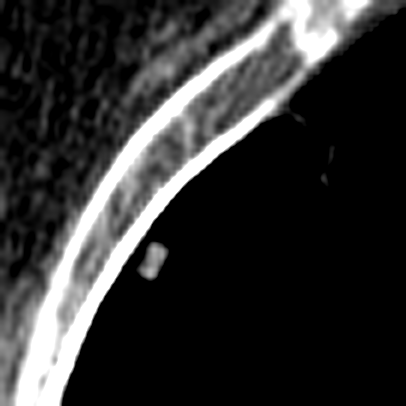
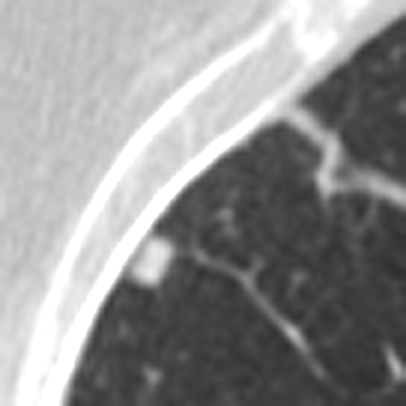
Chest CT, enlarged axial slice, shown in a soft-tissue window and a lung window.
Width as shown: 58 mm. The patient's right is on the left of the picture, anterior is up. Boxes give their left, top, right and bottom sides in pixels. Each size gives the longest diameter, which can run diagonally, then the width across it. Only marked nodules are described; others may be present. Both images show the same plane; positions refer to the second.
Description: This slice shows a solid nodule of about 8 by 5 mm in the lung. It is of uniform soft-tissue density and hides the vessels within it. Its bounding box is left=131, top=239, right=178, bottom=285.
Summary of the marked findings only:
Solid nodule in the lung, 6 mm in average diameter.